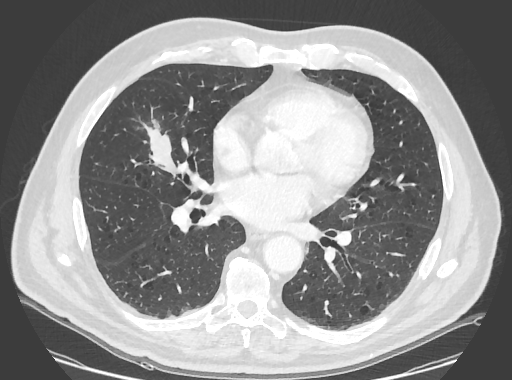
CT of the lungs, whole-chest slice followed by magnified views.
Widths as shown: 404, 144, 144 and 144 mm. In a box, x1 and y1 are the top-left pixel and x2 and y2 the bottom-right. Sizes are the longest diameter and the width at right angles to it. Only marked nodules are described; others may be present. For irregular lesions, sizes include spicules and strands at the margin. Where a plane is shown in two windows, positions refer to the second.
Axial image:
There is an irregularly shaped solid lung mass in the right lung, measuring about 50 x 20 mm. Its bounding box is x1=145 y1=119 x2=178 y2=177.
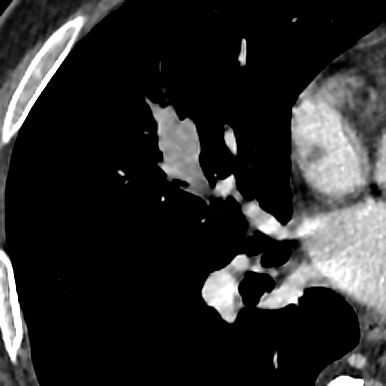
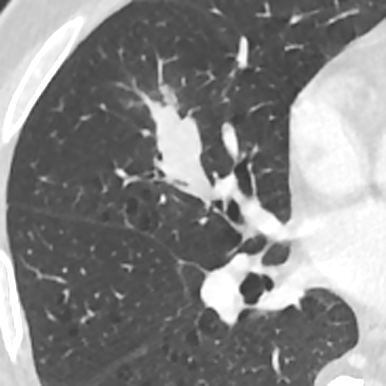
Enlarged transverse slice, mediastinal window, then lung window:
The lung mass measures about 50 x 20 mm here. It is of soft-tissue attenuation, about 60 HU. Its bounding box is x1=146 y1=84 x2=216 y2=208.
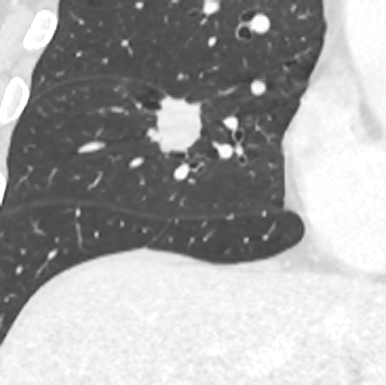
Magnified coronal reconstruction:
The lung mass measures about 22 x 19 mm here. It lies within x1=156 y1=96 x2=201 y2=151.
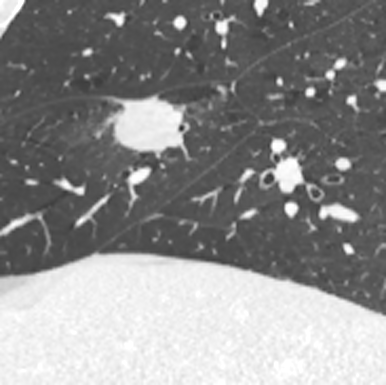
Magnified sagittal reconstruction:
About 30 x 21 mm here. Location on the image: x1=101 y1=96 x2=181 y2=151.
Summary: Solid lung mass in the right lung. It measures 50 x 20 mm on its widest slice and 21 mm from top to bottom, volume about 6.5 mL.